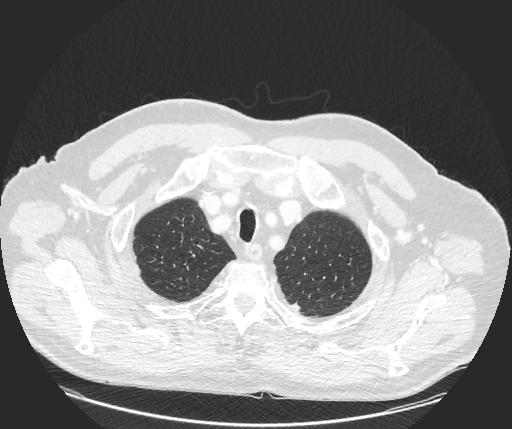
CT of the chest with intravenous contrast, series of four axial images, cranial to caudal, lung window (level -550, width 1400 HU).
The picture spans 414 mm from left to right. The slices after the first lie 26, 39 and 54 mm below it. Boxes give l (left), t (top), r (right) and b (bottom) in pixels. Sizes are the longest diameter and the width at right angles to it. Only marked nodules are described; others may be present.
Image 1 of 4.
No nodule is recorded at this level.
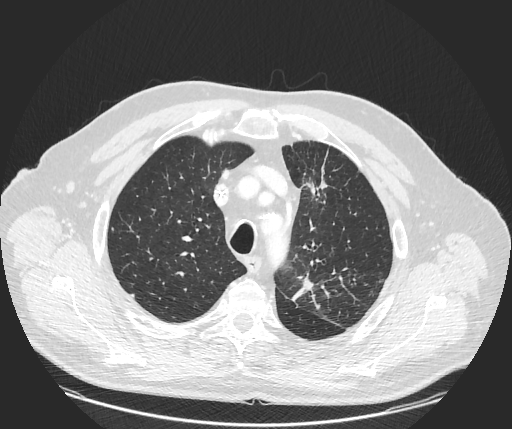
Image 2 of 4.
There is a solid nodule in the left upper lobe, anteriorly, measuring about 1.1 x 0.7 cm. Location on the image: l=319, t=175, r=327, b=188.
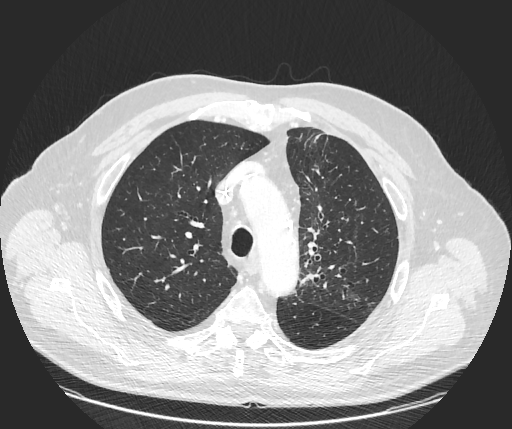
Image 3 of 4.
No nodule is recorded at this level.
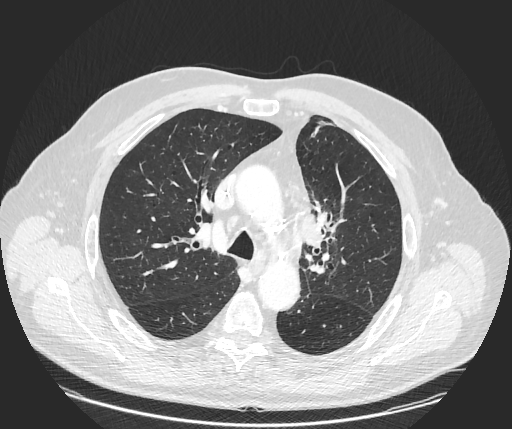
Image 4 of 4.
No nodule is recorded at this level.
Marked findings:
Nodule in the left upper lobe, up to 1.1 cm on these images.